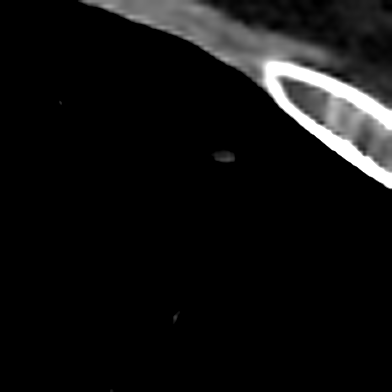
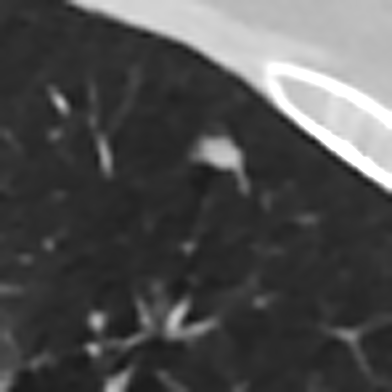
CT of the chest, multiplanar views of a nodule.
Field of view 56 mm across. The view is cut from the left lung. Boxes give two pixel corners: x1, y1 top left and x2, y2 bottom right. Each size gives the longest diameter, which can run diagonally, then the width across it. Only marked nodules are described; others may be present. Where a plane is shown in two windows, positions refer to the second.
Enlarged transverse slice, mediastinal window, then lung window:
This slice shows a nodule of about 7 x 4 mm in the left lung, peripheral. Distance to the pleura is about 8 mm. It lies within x1=201 y1=138 x2=243 y2=174.
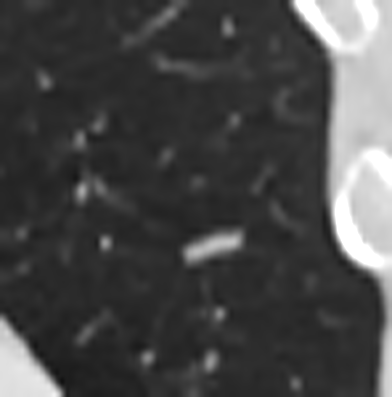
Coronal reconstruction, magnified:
There is a nodule in the left lung, measuring about 9 x 4 mm. Its bounding box is x1=187 y1=229 x2=244 y2=263.
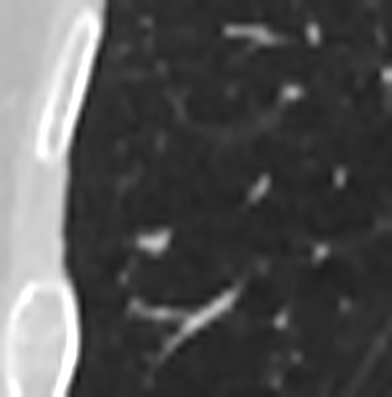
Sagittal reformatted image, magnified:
Nodule in the left lung, about 4 mm. It lies within x1=142 y1=229 x2=170 y2=254.
Impression: Nodule in the left lung, up to 9 mm on these images.